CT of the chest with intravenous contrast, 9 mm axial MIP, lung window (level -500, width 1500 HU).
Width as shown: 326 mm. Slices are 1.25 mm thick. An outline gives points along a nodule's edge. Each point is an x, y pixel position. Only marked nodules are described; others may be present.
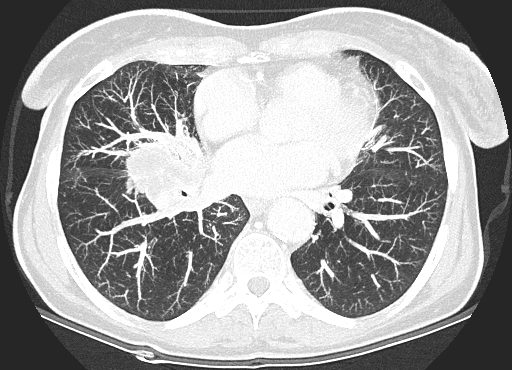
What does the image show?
A solid lung mass is seen in the right lung; it measures about 57 by 50 mm on this projection.
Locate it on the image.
Its edge follows 128,157 128,194 133,189 136,194 142,192 160,211 192,210 194,199 213,177 207,153 204,156 176,138 164,143 149,144 135,150.